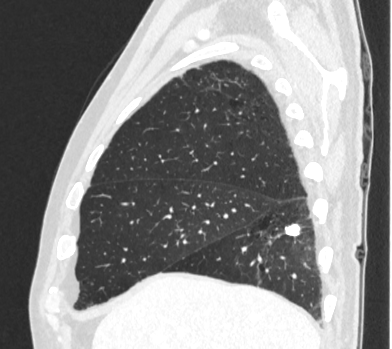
Thoracic CT, sagittal reformatted image, lung window.
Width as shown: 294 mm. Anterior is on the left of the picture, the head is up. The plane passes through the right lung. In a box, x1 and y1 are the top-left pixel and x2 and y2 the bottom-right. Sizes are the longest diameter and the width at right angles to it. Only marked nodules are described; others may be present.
Pulmonary nodule in the right lower lobe, posteriorly, about 12 x 10 mm. Its bounding box is x1=285 y1=224 x2=300 y2=236.